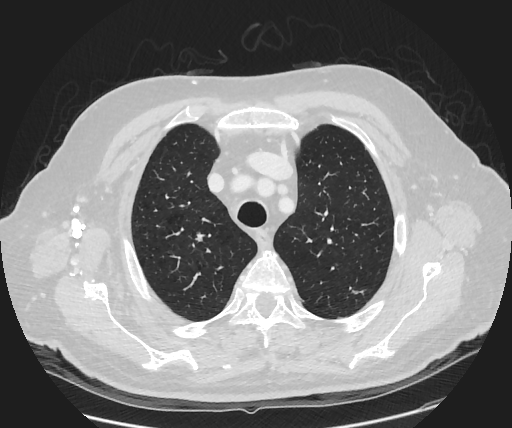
CT of the chest, transverse slice, lung window.
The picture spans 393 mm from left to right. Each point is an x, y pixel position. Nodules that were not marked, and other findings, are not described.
At least two nodules are seen on this slice. (1) Solid nodule, 7 mm, in the right upper lobe, at (199, 237). (2) Irregular nodule or cluster of touching nodules, 10 x 4 mm, in the left upper zone, posteriorly, at (355, 292).